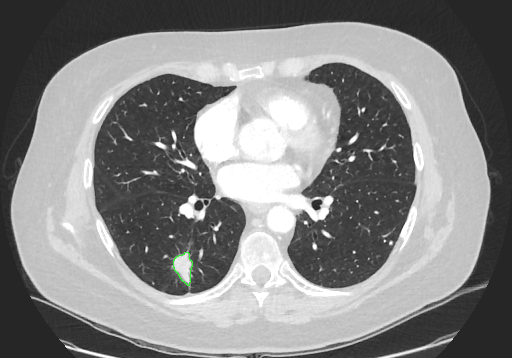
Thoracic CT, axial image, lung window settings.
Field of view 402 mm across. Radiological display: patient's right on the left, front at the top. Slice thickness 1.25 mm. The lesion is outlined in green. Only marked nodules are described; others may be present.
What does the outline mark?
Solid nodule in the right lung, posterior, subpleural, about 25 by 14 mm.
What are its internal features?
It is of uniform soft-tissue density and hides the vessels within it.